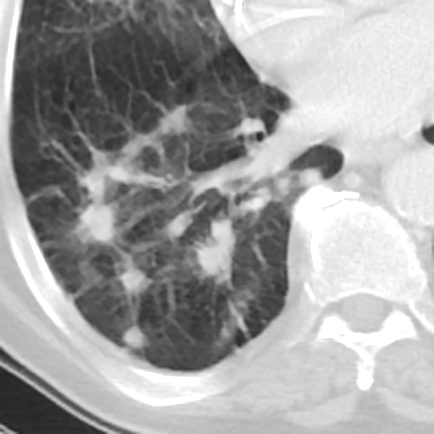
Chest CT, enlarged axial slice, lung window (level -450, width 1500 HU).
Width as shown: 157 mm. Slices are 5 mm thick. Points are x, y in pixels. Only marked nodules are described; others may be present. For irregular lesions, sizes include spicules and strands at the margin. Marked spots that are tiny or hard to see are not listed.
At least six lesions are seen on this slice. (1) 3.6 x 1.4 cm irregular mass or group of merging nodules, at (96, 220). (2) 1.0 x 0.8 cm nodule, subpleural, at (133, 337). (3) Irregular mass or group of merging nodules, 3.0 x 1.1 cm, at (172, 124). (4) Cluster of touching nodules or irregular nodule, 1.6 x 0.7 cm, away from the chest wall, at (183, 221). (5) Solid nodule, 2.5 x 1.6 cm, at (215, 261). (6) Band-like opacity, 2.4 x 0.8 cm, at (283, 187).